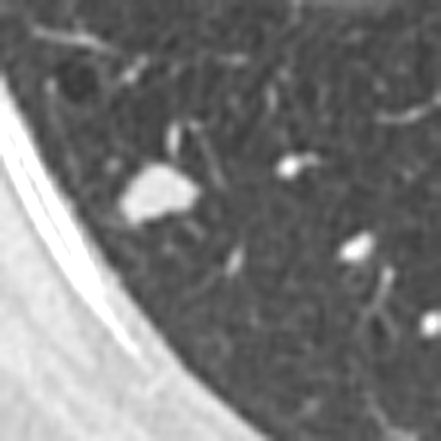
CT of the lungs, targeted axial slice, lung window.
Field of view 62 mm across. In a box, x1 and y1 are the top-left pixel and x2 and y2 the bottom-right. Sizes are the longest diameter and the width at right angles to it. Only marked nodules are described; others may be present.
A solid nodule is seen in the lung, subpleural; it measures about 1.0 x 0.6 cm on this slice. Position: x1=129 y1=172 x2=195 y2=219.